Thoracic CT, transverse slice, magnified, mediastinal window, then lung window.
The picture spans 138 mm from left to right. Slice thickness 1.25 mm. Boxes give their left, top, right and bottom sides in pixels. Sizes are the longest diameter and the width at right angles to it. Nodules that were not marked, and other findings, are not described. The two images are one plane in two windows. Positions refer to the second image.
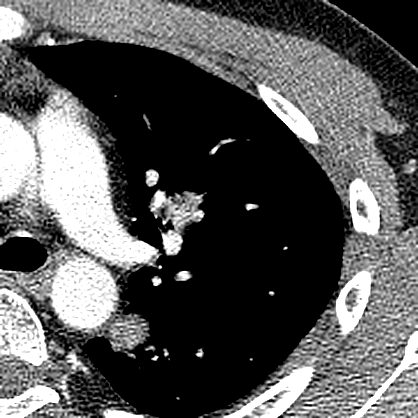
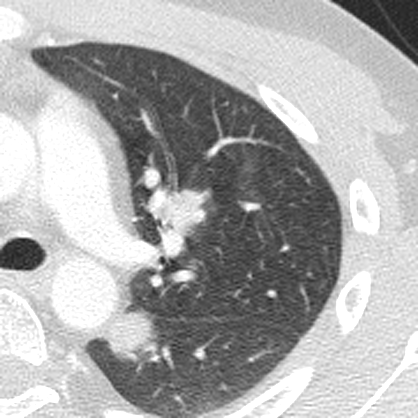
Findings: There are two pulmonary nodules on this slice. (1) Solid nodule, 18 x 11 mm, within left=109, top=316, right=154, bottom=352. (2) Solid nodule, 22 x 16 mm, within left=153, top=189, right=216, bottom=232.
Impression: Two pulmonary nodules, the largest 22 mm on this slice.